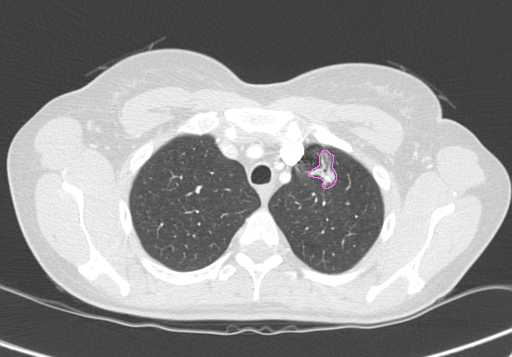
Chest CT with intravenous contrast, transverse slice at the level of the upper lung zones, lung window.
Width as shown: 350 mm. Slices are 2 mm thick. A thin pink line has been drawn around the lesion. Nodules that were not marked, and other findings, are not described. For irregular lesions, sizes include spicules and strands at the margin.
On this image: There is a lobulated or irregular nodule in the left upper lobe, anteriorly, measuring about 2.5 x 1.8 cm.